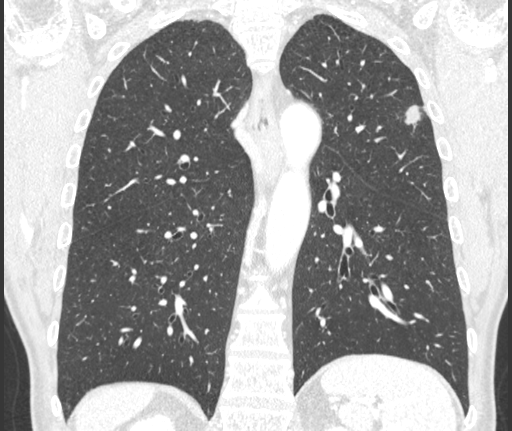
Thoracic CT, contrast-enhanced, coronal reformatted image, lung window.
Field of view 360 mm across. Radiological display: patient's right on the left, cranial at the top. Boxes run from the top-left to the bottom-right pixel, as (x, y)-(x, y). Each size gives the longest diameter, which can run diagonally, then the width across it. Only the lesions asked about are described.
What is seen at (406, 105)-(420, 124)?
Solid pulmonary nodule in the left upper lobe, about 15 by 11 mm.